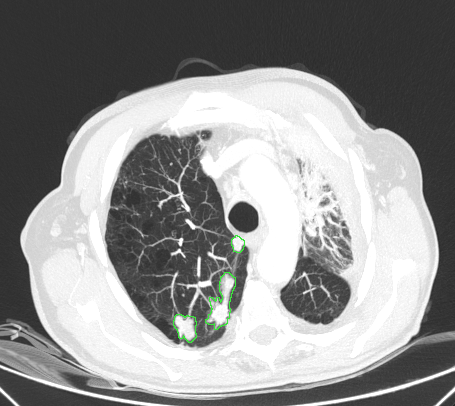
Thoracic CT with intravenous contrast, axial MIP over 11 mm, lung window.
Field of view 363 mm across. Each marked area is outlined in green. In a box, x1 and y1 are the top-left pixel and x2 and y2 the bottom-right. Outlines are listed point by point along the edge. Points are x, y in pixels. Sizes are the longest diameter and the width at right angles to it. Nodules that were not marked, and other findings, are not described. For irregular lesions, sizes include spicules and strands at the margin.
This projection shows at least three lesions. (1) Solid pulmonary nodule, 24 by 18 mm, in the right upper zone, posterior, outline 177,315 175,317 174,324 178,329 179,336 181,337 183,334 190,341 195,336 194,318 187,316 184,318 180,315. (2) Group of merging nodules or irregular mass, 46 by 18 mm, posteriorly, outline 228,273 220,282 222,301 220,303 217,298 215,302 210,298 213,309 206,321 214,322 215,328 225,323 228,317 228,301 234,285 234,278. (3) Solid pulmonary nodule, 13 by 10 mm, within x1=232 y1=236 x2=243 y2=251.